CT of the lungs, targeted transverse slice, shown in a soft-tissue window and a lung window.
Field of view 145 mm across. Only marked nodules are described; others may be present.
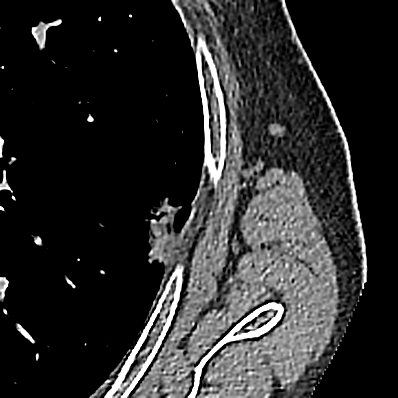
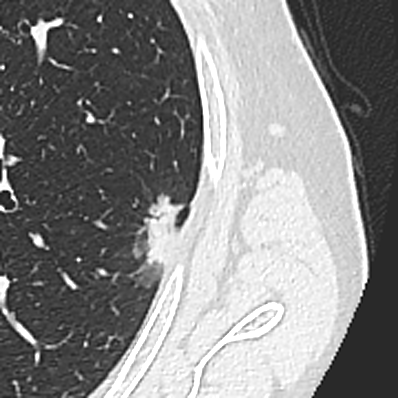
Findings: There is a nodule in the lung, abutting the pleura, measuring about 27 by 17 mm.
Conclusion: 27 mm nodule in the lung.